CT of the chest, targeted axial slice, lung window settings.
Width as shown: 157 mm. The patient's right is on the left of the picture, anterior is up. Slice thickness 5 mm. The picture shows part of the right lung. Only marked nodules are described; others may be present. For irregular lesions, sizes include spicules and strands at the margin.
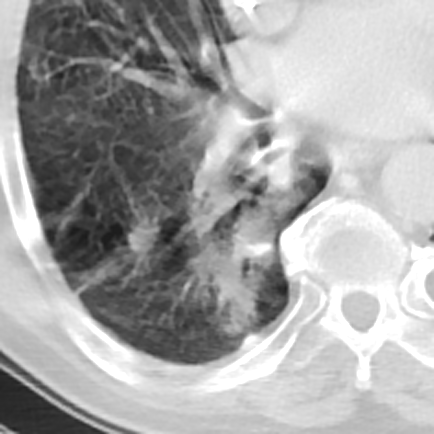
Irregular mass or group of merging nodules in the right lung, about 57 by 35 mm.